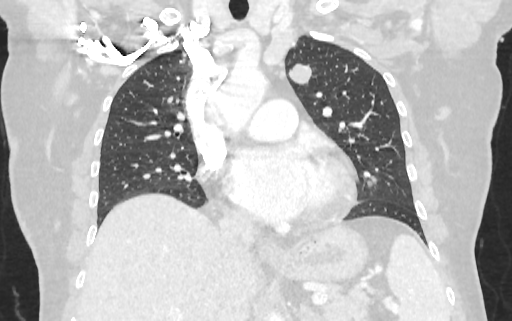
CT of the lungs, coronal reconstruction, lung window (level -500, width 1500 HU).
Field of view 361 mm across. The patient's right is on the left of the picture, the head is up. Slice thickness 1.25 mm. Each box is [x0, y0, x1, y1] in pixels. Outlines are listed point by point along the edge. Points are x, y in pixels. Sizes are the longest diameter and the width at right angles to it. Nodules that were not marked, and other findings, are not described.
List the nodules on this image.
There are two pulmonary nodules on this plane. (1) 6 by 4 mm nodule in the right upper lung, within [167, 96, 173, 103]. (2) Solid nodule, 17 by 16 mm, in the upper zone of the left lung, outline 298,62 297,64 295,64 293,69 290,69 289,75 291,79 299,84 304,84 308,82 311,75 311,68 308,66 304,66 301,62.